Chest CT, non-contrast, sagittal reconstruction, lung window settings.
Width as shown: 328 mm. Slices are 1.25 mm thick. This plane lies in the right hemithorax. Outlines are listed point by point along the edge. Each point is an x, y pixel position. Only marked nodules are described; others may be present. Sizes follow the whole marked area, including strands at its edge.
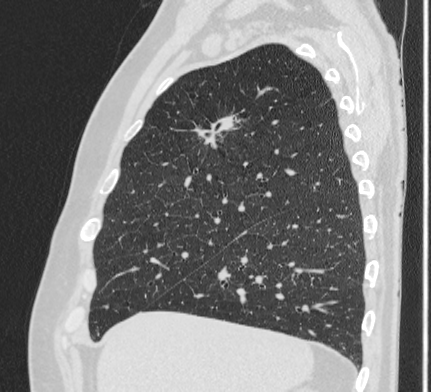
FINDINGS: Solid nodule in the right upper lobe, about 29 by 15 mm. Its edge follows 233,120 231,118 220,118 216,123 212,123 212,128 210,130 198,130 198,133 201,137 204,136 207,142 212,142 215,140 217,132 232,127.
Impression: 29 mm solid nodule in the right upper lobe.